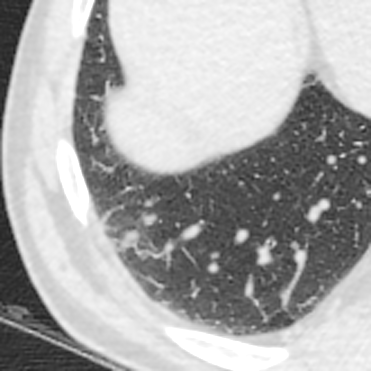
CT of the lungs, series of seven enlarged axial images, cranial to caudal, lung window settings.
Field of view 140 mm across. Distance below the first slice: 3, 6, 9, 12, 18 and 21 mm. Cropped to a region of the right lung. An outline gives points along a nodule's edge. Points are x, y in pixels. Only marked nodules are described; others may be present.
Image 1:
There is a solid nodule in the right lung, measuring about 10 x 8 mm. Its outline runs through 138,232 128,230 116,241 117,248 122,253 136,248 141,240.
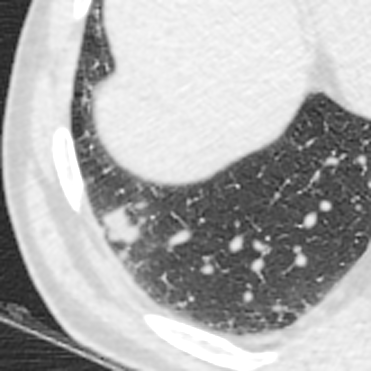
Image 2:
This slice shows a solid nodule of about 16 x 15 mm in the right lung. Its edge follows 125,207 106,214 103,218 108,230 108,241 111,244 133,244 141,236 140,229 130,222.
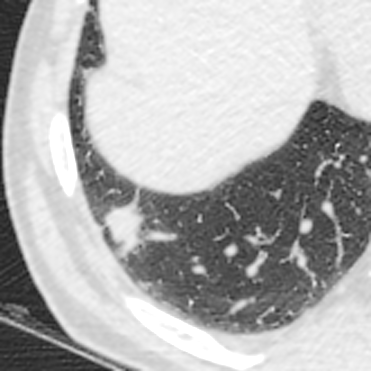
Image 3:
A solid nodule is seen in the right lung; it measures about 27 x 16 mm on this slice. Its edge follows 138,192 131,202 122,207 113,207 106,216 106,226 115,244 115,255 120,260 131,255 143,243 141,230 145,214 141,208.
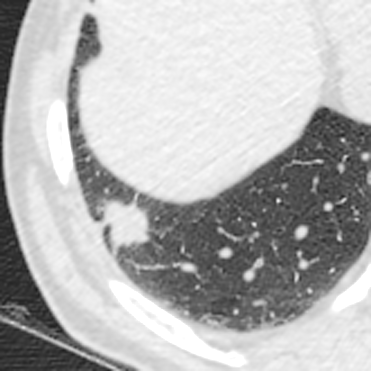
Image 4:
This slice shows a solid nodule of about 25 x 22 mm in the right lung. It is dense throughout, with no ground-glass part. Its edge follows 99,201 97,205 99,219 110,232 113,255 122,249 145,246 152,241 150,218 136,201 124,202 118,198 104,198.
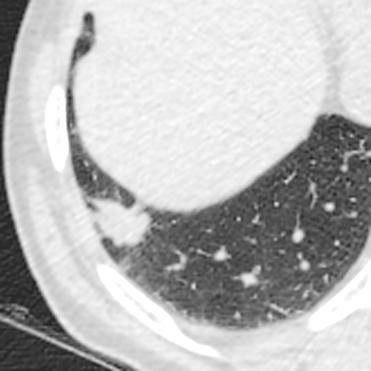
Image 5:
A solid nodule is seen in the right lung; it measures about 27 x 20 mm on this slice. Its edge follows 89,198 99,232 105,240 123,249 132,249 140,246 147,239 154,225 154,219 145,205 137,202 127,207 115,200.
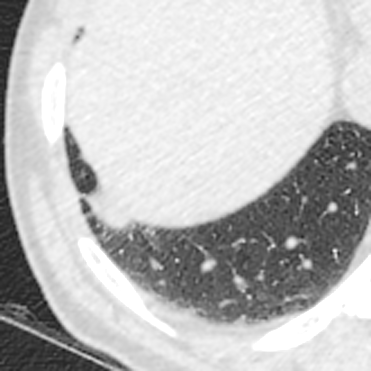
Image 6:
There is a solid nodule in the right lung, measuring about 23 x 13 mm. Its edge follows 81,196 97,221 111,233 124,235 133,229 134,221 100,185.
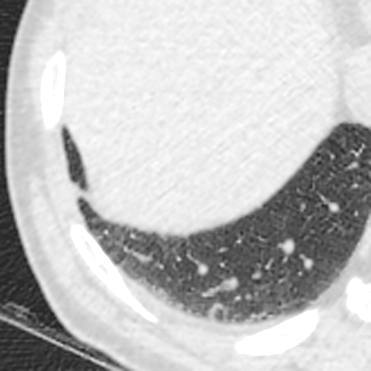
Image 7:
An elongated opacity is seen in the right lung; it measures about 21 x 4 mm on this slice. Outline: 74,188 77,195 100,218 111,224 117,223 91,196 77,187.
Impression: Solid nodule in the right lung, up to 27 mm on these images.